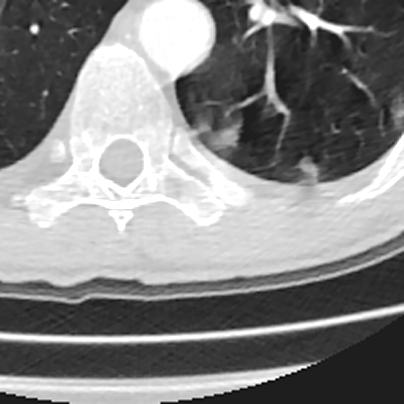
Thoracic CT, four enlarged axial slices from top to bottom, lung window (level -450, width 1500 HU).
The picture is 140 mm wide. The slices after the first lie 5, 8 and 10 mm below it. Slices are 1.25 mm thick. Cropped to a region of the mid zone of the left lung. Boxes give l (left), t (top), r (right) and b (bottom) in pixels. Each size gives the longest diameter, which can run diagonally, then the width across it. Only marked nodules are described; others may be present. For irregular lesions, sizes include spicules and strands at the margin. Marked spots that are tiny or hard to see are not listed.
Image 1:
This slice shows at least two nodules. (1) 17 by 13 mm irregular nodule or cluster of touching nodules in the left mid lung, within l=195, t=117, r=242, b=153. (2) 10 by 9 mm cluster of touching nodules or irregular nodule in the left lung, in contact with the chest wall pleura, within l=295, t=156, r=318, b=183.
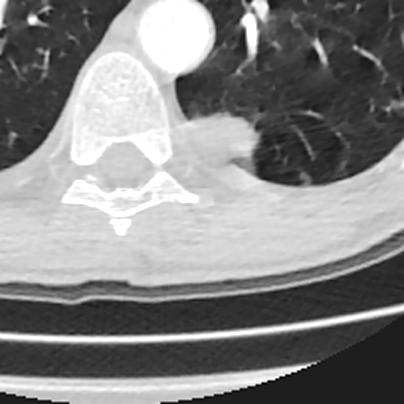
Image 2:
Solid pulmonary nodule in the left mid lung, about 28 by 18 mm. It is dense throughout, with no ground-glass part. Location on the image: l=192, t=113, r=256, b=169.
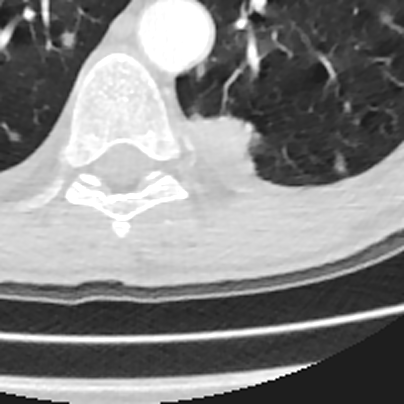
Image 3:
There are seven pulmonary lesions on this slice. (1) 5 mm pulmonary nodule, within l=6, t=133, r=21, b=142. (2) Pulmonary nodule, 6 mm, within l=61, t=34, r=76, b=50. (3) 6 by 4 mm pulmonary nodule in the left lung, against the mediastinum or hilum, within l=196, t=64, r=207, b=80. (4) 31 by 16 mm solid lung mass in the left mid lung, within l=186, t=113, r=260, b=175. (5) 9 by 4 mm pulmonary nodule in the left lung, within l=335, t=149, r=347, b=173. (6) 4 mm pulmonary nodule in the left lung, away from the chest wall, within l=345, t=102, r=352, b=114. (7) Pulmonary nodule, 5 mm, in the left lung, surrounded by aerated lung, within l=382, t=14, r=393, b=25.
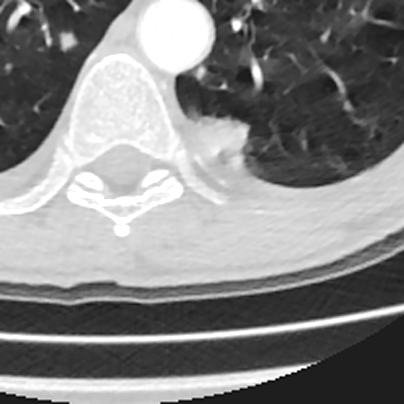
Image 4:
Four nodules are seen on this slice. (1) Pulmonary nodule, 3 mm, within l=4, t=65, r=13, b=70. (2) 7 mm pulmonary nodule, within l=61, t=32, r=78, b=50. (3) 6 mm pulmonary nodule in the left lung, against the mediastinum or hilum, within l=196, t=66, r=209, b=82. (4) 29 by 16 mm solid pulmonary nodule in the left mid lung, within l=189, t=117, r=252, b=175.
Summary: Multiple pulmonary lesions in both lungs.